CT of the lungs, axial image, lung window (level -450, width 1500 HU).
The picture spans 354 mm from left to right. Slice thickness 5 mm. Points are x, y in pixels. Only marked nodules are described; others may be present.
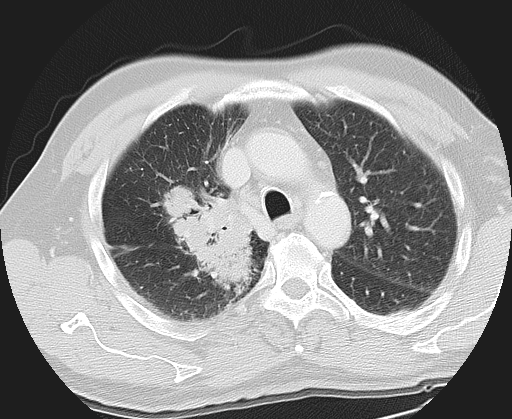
This slice shows a solid mass of about 8.8 x 5.1 cm in the right upper lobe, abutting the mediastinal or hilar structures. Position: (218, 236).